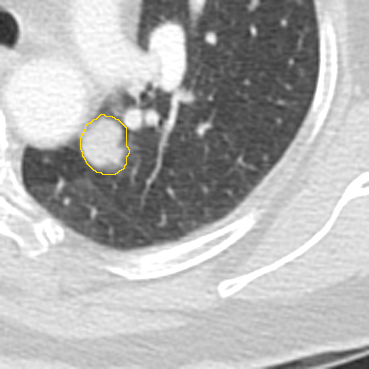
CT of the chest, enlarged axial slice, lung window settings.
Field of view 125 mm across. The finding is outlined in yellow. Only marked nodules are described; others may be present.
On this image: There is a solid nodule in the lung, measuring about 20 by 16 mm.